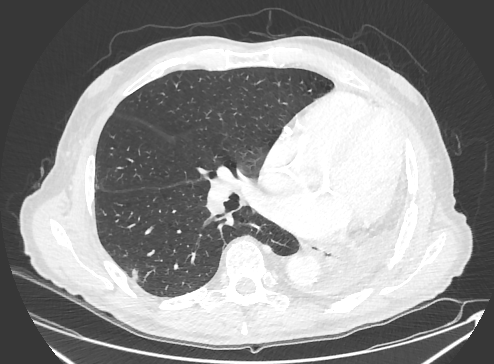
Thoracic CT with intravenous contrast, series of six axial images, cranial to caudal, lung window.
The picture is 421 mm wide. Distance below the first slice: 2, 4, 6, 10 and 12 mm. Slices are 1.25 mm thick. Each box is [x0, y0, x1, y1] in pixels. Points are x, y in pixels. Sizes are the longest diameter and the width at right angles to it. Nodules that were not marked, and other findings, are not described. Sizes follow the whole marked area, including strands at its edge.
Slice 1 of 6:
This slice shows a solid nodule of about 10 x 6 mm in the right lung, posteriorly. This slice passes near its upper edge. Its bounding box is [132, 269, 138, 280].
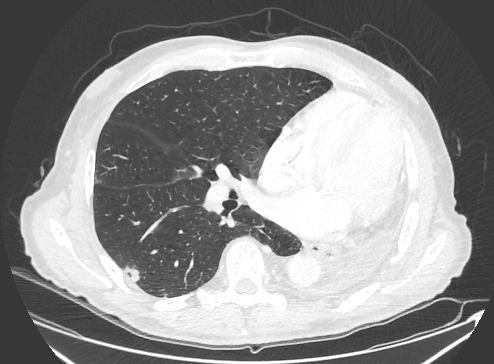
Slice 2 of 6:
This slice shows a solid nodule of about 15 x 11 mm in the right lung, posteriorly. Position: [124, 267, 139, 281].
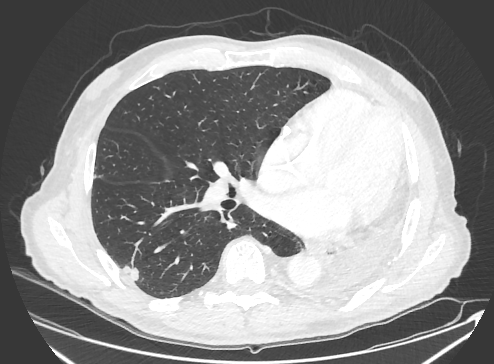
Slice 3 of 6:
A solid nodule is seen in the right lung, posteriorly; it measures about 16 x 10 mm on this slice. Location on the image: [123, 266, 138, 280].
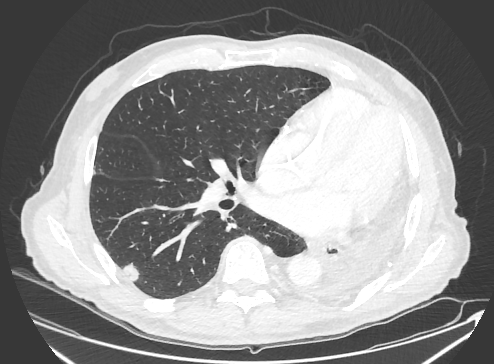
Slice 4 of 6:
There is a solid nodule in the right lung, posteriorly, abutting the pleura, measuring about 16 x 12 mm. It lies within [123, 264, 139, 280].
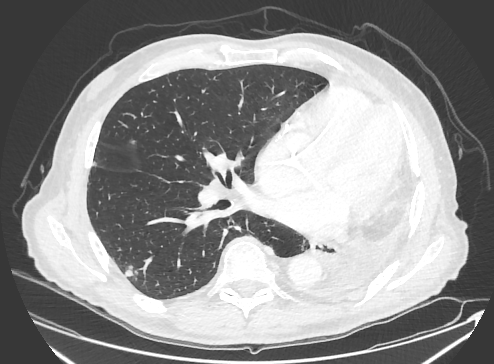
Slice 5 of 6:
A solid nodule is seen in the right lung, posterior, against the costal pleura; it measures about 16 x 12 mm on this slice. Location on the image: [125, 266, 139, 282].
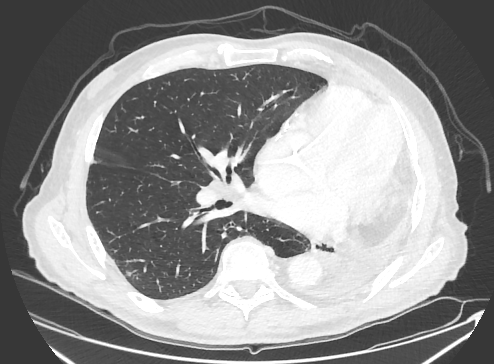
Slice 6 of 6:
Solid nodule in the right lung, posterior, about 6 x 4 mm. This slice passes near its lower edge. Location on the image: (128, 275).
Impression: Solid nodule in the right lung. It is 16 x 12 mm at its widest and spans 13 mm craniocaudally.